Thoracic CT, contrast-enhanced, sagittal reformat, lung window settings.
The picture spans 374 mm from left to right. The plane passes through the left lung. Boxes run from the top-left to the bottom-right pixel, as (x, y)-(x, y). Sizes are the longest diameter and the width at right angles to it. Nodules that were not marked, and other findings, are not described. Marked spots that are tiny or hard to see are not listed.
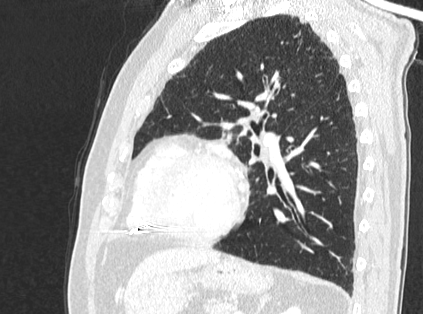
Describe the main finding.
This plane shows a solid lesion of about 11 x 8 mm in the left lung.
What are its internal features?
It is of uniform soft-tissue density and hides the vessels within it.
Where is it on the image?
Its bounding box is (222, 133)-(232, 139).